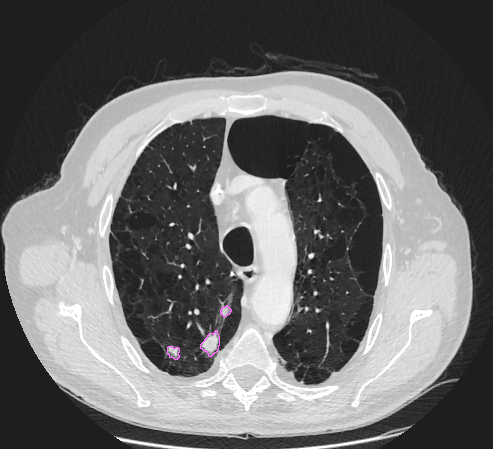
CT of the chest with intravenous contrast, axial image at the level of the upper lung zones, lung window (level -450, width 1500 HU).
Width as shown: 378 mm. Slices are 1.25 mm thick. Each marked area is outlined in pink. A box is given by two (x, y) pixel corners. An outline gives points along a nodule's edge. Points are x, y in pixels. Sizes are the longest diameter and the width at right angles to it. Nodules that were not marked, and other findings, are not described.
There are three pulmonary nodules on this slice. (1) 10 x 8 mm solid nodule in the right upper lung, posteriorly, within (168, 347)-(178, 358). (2) Solid nodule, 20 x 13 mm, in the upper zone of the right lung, posterior, outline (216, 331) (213, 336) (212, 334) (210, 334) (201, 345) (201, 347) (208, 351) (209, 355) (215, 351) (217, 348) (218, 337) (216, 334). (3) Nodule, 7 mm, in the right upper lung, posteriorly, within (221, 306)-(230, 315).